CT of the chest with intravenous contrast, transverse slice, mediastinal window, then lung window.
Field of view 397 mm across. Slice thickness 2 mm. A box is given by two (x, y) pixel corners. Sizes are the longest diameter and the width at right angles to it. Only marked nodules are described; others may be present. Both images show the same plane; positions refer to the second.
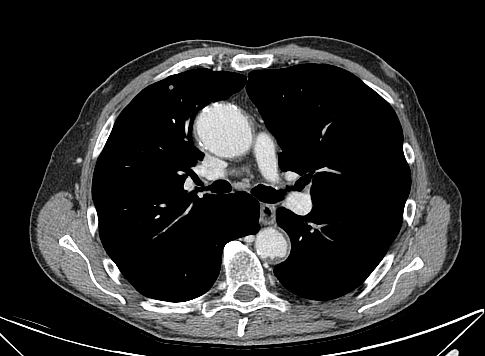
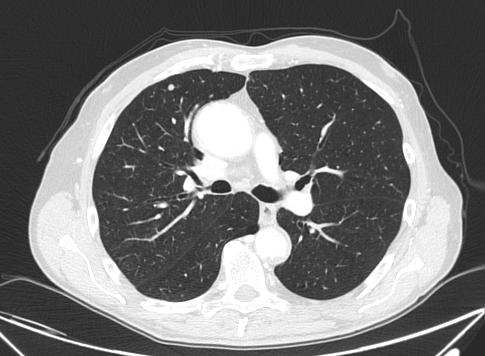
{"findings": "There is a nodule in the mid zone of the right lung, anteriorly, peripheral, measuring about 8 x 6 mm.", "position": "(167, 84)-(175, 91).", "impression": "8 mm nodule in the mid zone of the right lung."}